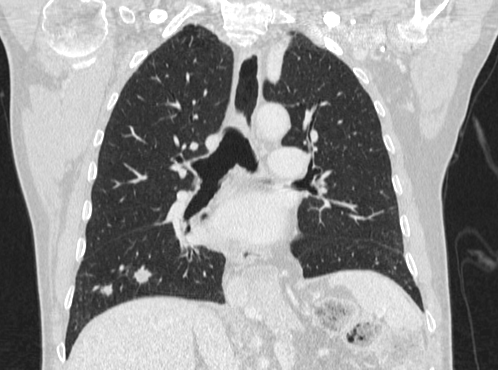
Thoracic CT, contrast-enhanced, coronal reconstruction, lung window.
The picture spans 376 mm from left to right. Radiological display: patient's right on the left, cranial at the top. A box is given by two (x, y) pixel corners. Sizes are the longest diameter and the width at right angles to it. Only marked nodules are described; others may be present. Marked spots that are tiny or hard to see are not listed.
- Findings: A solid nodule is seen in the right lower zone; it measures about 14 by 11 mm on this plane.
- Appearance: It is of uniform soft-tissue density and hides the vessels within it.
- Position: Its bounding box is (134, 270)-(151, 282).